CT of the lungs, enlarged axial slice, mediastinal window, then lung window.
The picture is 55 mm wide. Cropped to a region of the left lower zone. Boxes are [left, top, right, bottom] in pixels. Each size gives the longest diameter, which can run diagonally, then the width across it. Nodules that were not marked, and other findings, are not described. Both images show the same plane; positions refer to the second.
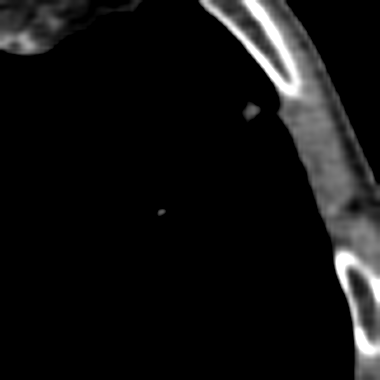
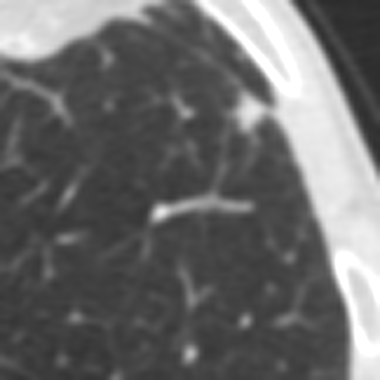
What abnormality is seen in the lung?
This slice shows a nodule of about 6 mm in the left lower zone, against the costal pleura.
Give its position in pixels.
Location on the image: [235, 91, 276, 135].